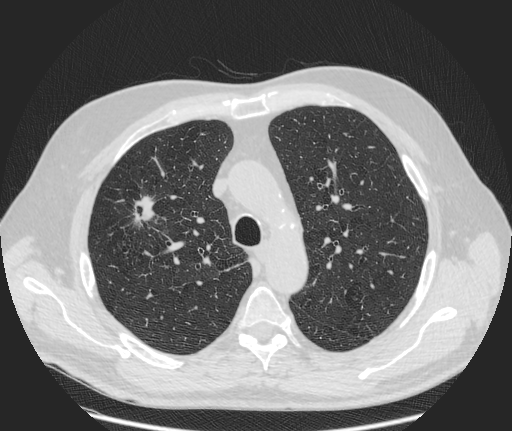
CT of the lungs, whole-chest slice followed by magnified views.
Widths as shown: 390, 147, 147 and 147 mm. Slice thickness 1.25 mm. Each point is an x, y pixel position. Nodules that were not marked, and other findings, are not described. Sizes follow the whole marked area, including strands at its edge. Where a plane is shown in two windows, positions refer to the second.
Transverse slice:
This slice shows a solid nodule of about 22 by 19 mm in the right upper zone, surrounded by aerated lung. Position: (143, 210).
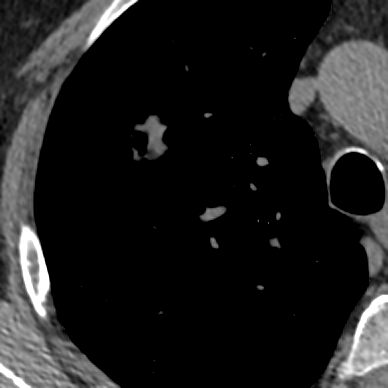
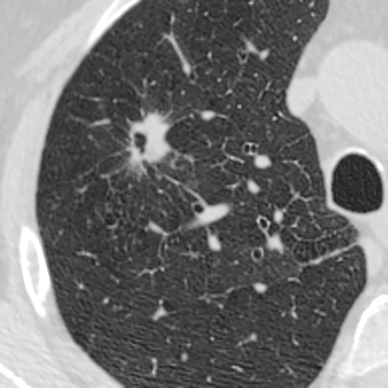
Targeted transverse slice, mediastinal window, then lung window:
At this level it is about 22 by 19 mm. It contains a lucency, either an air bronchogram or cavitation.
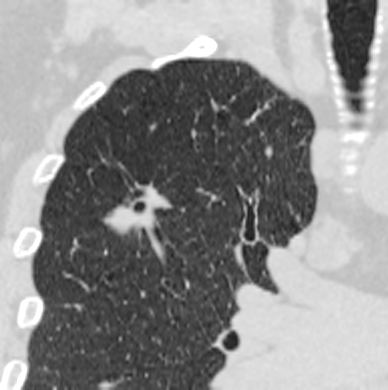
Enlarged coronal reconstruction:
At this level it is about 24 by 15 mm.
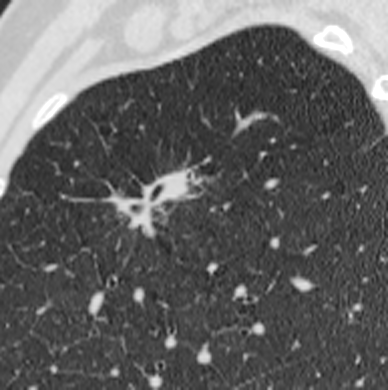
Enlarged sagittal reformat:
It measures about 29 by 16 mm on this plane.
Impression: Solid nodule in the right upper lung, up to 29 mm on these images.